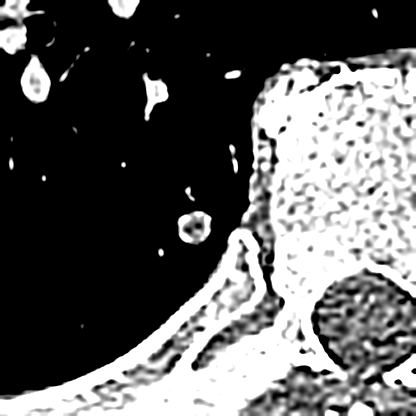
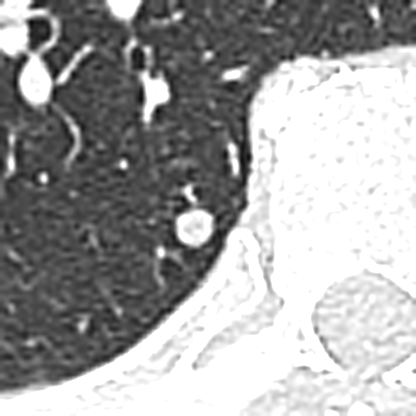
Thoracic CT, magnified axial slice, shown in a soft-tissue window and a lung window.
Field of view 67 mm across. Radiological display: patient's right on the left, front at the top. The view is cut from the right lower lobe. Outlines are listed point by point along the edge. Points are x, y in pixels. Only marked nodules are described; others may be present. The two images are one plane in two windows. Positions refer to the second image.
This slice shows a solid pulmonary nodule of about 6 mm in the right lower lobe. It is of uniform soft-tissue density and hides the vessels within it. Its outline runs through 191,210 179,220 178,231 185,242 199,246 213,236 214,223.